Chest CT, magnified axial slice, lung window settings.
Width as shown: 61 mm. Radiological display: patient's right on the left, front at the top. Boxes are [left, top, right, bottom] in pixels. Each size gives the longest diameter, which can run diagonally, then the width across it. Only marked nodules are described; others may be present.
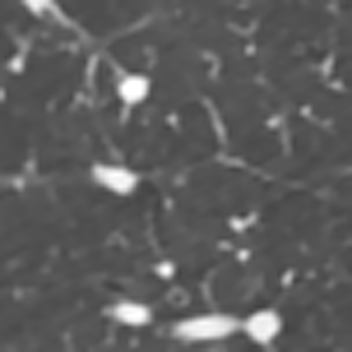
Description: This slice shows a solid nodule of about 0.6 x 0.6 cm in the lung, away from the chest wall. Position: [120, 74, 152, 108].
Impression: Solid nodule in the lung, mean diameter 0.6 cm.